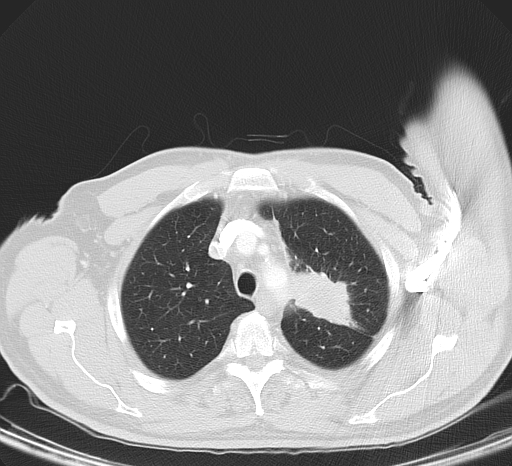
Thoracic CT, axial slice, lung window (level -500, width 1500 HU).
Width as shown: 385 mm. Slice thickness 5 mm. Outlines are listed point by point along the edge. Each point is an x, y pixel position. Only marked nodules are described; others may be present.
FINDINGS: There is a solid mass in the left upper lobe, against the mediastinum or hilum, measuring about 5.9 x 3.8 cm. It is dense throughout, with no ground-glass part. Outline: 292,274 290,300 294,299 296,305 308,310 316,318 349,327 351,310 347,303 349,298 344,282 333,283 324,274 295,272.
Summary: 5.9 cm solid mass in the left upper lobe.